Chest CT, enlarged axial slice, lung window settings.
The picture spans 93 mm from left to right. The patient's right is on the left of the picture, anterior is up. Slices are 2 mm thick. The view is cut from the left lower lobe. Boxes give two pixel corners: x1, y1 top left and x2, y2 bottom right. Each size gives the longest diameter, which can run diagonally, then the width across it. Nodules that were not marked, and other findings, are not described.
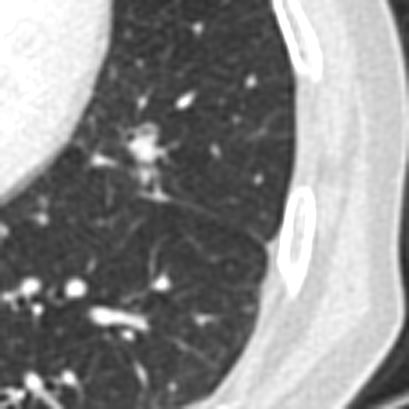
This slice shows a solid nodule of about 0.7 x 0.6 cm in the left lower lobe. Position: x1=131 y1=139 x2=158 y2=163.